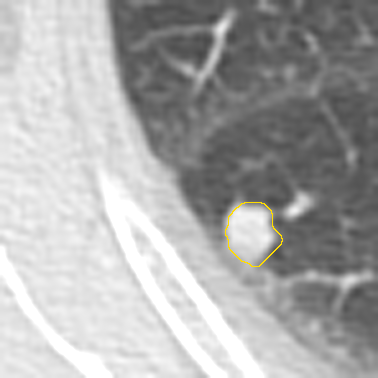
CT of the chest, magnified axial slice, lung window (level -600, width 1600 HU).
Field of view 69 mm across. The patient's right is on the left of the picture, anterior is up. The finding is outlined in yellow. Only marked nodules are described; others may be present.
This slice shows a solid nodule of about 11 x 9 mm in the lung. It is dense throughout, with no ground-glass part.